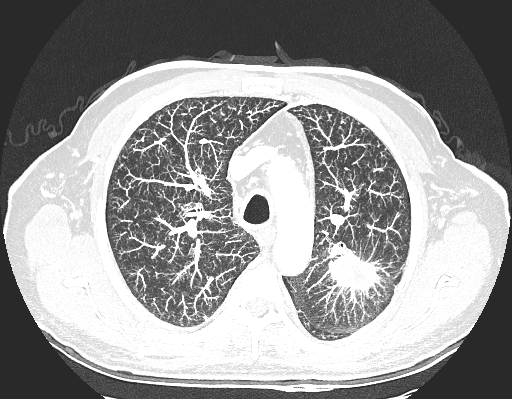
CT of the chest, contrast-enhanced, axial MIP over 10 mm, lung window (level -550, width 1400 HU).
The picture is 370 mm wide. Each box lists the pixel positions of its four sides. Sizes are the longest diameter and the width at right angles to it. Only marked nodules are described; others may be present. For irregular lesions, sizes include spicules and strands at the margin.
Findings: Solid mass in the left upper zone, about 4.3 x 3.8 cm. Its bounding box is left=324, top=249, right=381, bottom=297.
Conclusion: Left upper zone: solid mass, 4.3 cm.